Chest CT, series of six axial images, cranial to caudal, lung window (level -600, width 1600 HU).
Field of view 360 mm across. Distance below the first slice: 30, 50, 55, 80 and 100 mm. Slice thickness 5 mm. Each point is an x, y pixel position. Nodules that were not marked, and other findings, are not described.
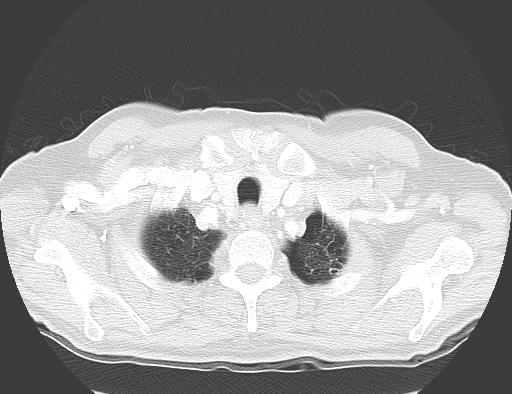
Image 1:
No marked nodule on this slice.
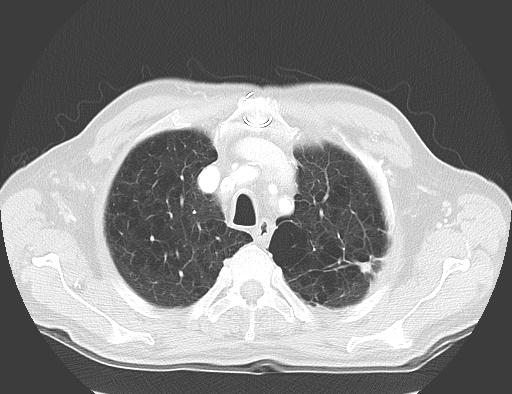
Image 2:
Solid nodule in the upper zone of the left lung, posterior, subpleural, about 10 by 9 mm. It is dense throughout, with no ground-glass part. Distance to the pleura is about 3 mm. Position: (365, 267).
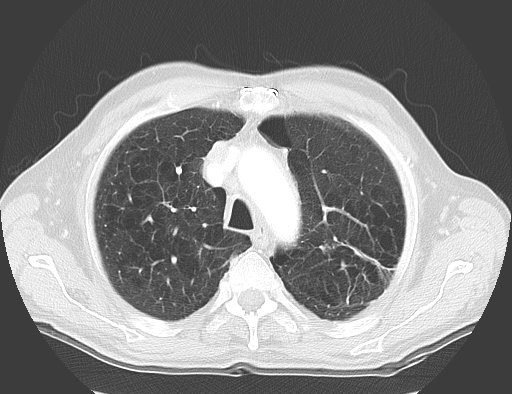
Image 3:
No nodule is marked on this slice.
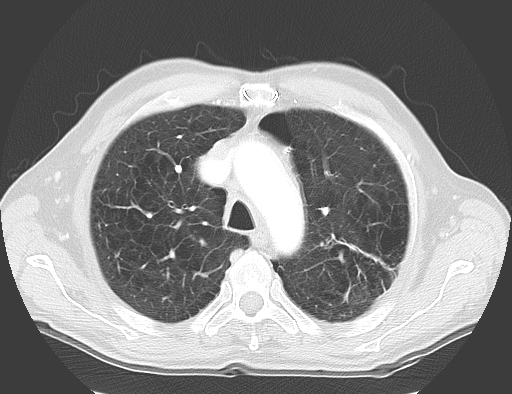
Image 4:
No marked nodule on this slice.
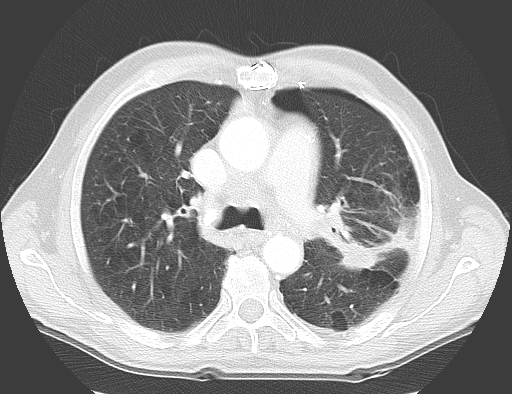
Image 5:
There is a solid mass in the left lung, measuring about 35 by 19 mm. Position: (353, 255).
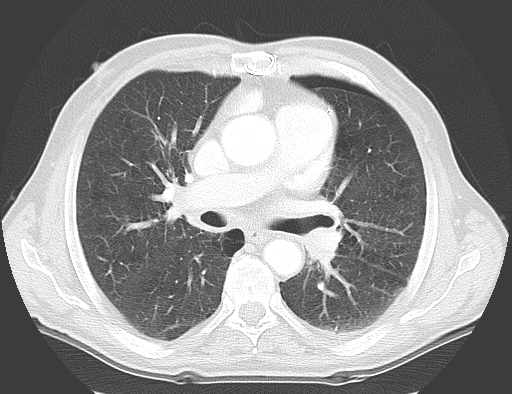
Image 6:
No nodule is recorded at this level.
Impression: These slices show two lesions in the left lung.